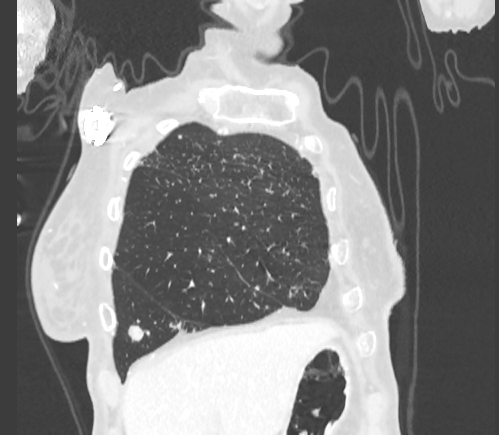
CT of the chest, coronal reformat, lung window (level -600, width 1600 HU).
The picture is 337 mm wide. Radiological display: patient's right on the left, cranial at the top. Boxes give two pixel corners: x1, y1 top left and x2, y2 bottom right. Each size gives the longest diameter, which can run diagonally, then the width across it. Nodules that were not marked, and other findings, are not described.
On this image: This plane shows a solid nodule of about 12 by 9 mm in the right lung. It is of uniform soft-tissue density and hides the vessels within it. Its bounding box is x1=129 y1=326 x2=142 y2=340.
Conclusion: Solid nodule in the right lung, 12 mm.